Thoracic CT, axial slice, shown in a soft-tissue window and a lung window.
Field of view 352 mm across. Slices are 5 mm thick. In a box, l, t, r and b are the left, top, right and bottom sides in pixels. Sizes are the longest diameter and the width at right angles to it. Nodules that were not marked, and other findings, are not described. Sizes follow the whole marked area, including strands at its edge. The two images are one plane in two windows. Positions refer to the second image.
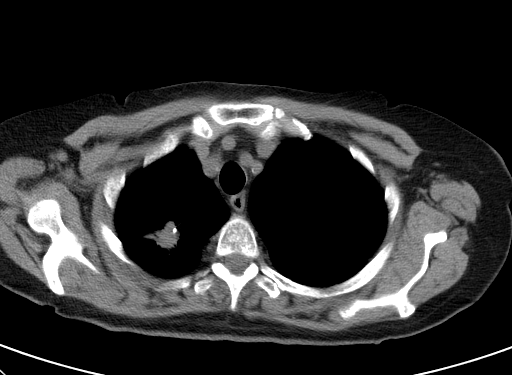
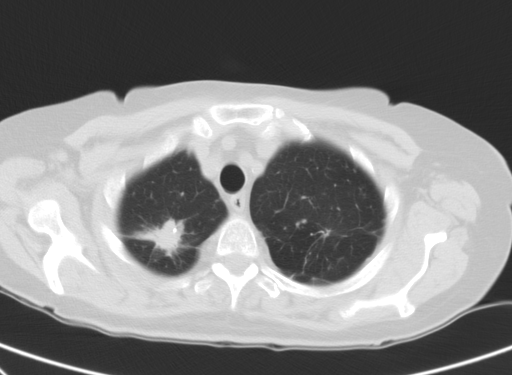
On this image: There are two pulmonary lesions on this slice. (1) 3.6 x 2.6 cm solid mass in the right apical zone, subpleural, within l=134, t=218, r=185, b=256. (2) 0.7 x 0.4 cm nodule, within l=321, t=230, r=331, b=237.
Impression: Multiple pulmonary lesions, up to 3.6 cm here.